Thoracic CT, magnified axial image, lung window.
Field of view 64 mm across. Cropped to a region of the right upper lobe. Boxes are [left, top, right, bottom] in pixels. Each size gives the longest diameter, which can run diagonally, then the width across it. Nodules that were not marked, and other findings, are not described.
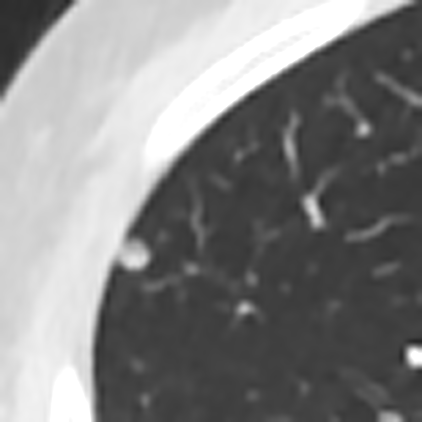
Description: Pulmonary nodule in the right upper lobe, abutting the pleura, about 6 mm. Position: [115, 236, 152, 273].
Conclusion: Right upper lobe: pulmonary nodule, 6 mm.